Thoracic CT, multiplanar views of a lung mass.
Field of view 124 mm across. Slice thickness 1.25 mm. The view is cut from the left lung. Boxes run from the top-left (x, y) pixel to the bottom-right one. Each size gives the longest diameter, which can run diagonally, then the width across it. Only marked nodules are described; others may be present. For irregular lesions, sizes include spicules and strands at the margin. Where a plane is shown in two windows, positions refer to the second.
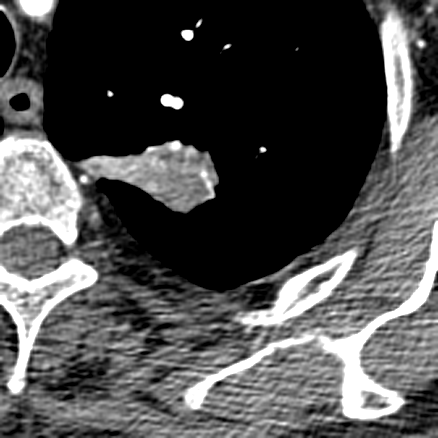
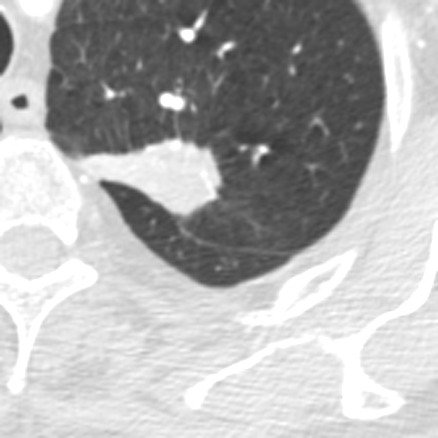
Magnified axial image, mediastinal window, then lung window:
An irregular solid lung mass is seen in the left lung; it measures about 40 by 20 mm on this slice. On the soft-tissue window it remains visible, about 60 HU. Position: (79, 139) to (217, 211).
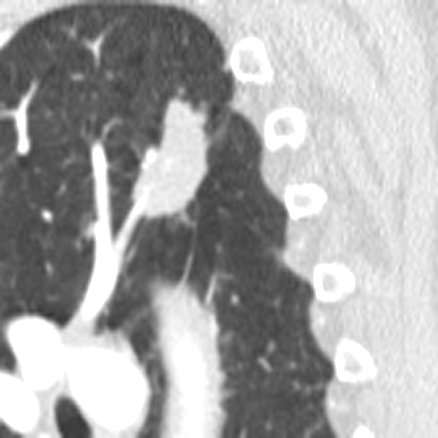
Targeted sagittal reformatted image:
The lung mass measures about 34 by 17 mm here. Location on the image: (133, 102) to (204, 215).
Summary: Solid lung mass in the left lung. It measures 40 by 20 mm on its widest slice and 35 mm from top to bottom, volume about 9.4 mL.